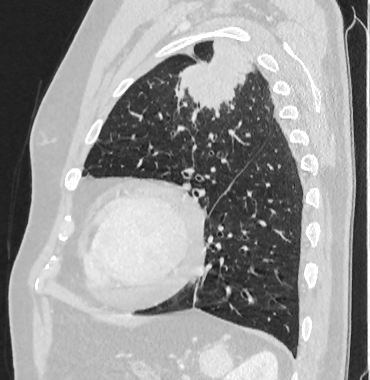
Chest CT, sagittal reconstruction, lung window.
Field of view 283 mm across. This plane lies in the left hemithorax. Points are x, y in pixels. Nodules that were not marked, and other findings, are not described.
Findings: Lobulated or irregular solid mass in the left upper lobe, about 64 x 50 mm. Position: (212, 83).
Conclusion: Solid mass in the left upper lobe, 64 mm.